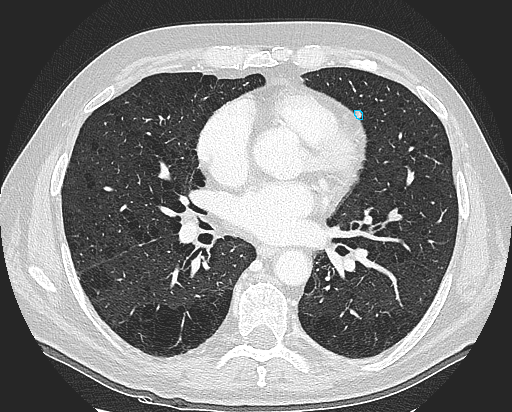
CT of the lungs, contrast-enhanced, transverse slice, lung window.
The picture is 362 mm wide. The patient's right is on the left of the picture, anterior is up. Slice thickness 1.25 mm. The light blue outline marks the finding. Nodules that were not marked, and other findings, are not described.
Description: A solid nodule is seen in the left mid lung, anterior; it measures about 6 by 4 mm on this slice.